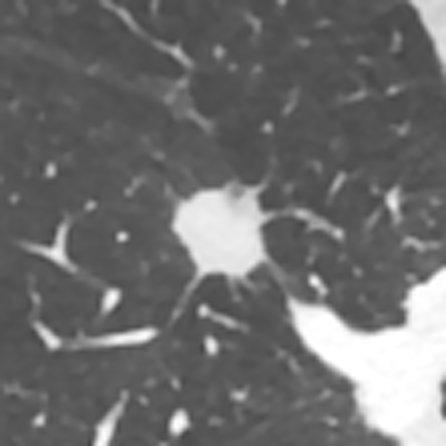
Thoracic CT, targeted axial slice, lung window.
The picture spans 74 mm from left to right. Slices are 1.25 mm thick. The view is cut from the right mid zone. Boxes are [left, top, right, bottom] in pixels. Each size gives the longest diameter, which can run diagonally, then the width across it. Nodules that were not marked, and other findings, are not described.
There is a solid lung nodule in the right mid lung, away from the chest wall, measuring about 1.7 x 1.5 cm. Its bounding box is [181, 193, 264, 276].